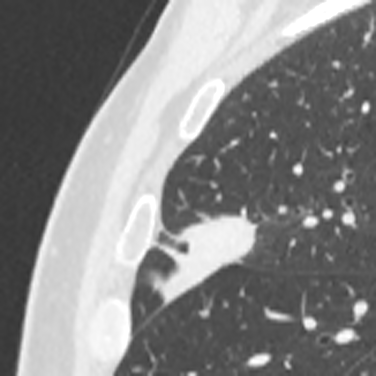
Chest CT, enlarged sagittal reconstruction, lung window (level -600, width 1500 HU).
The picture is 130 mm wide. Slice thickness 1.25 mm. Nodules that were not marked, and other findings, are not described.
Findings: A lobulated or irregular solid mass is seen in the lung; it measures about 4.3 x 2.3 cm on this plane.
Impression: 4.3 cm solid mass in the lung.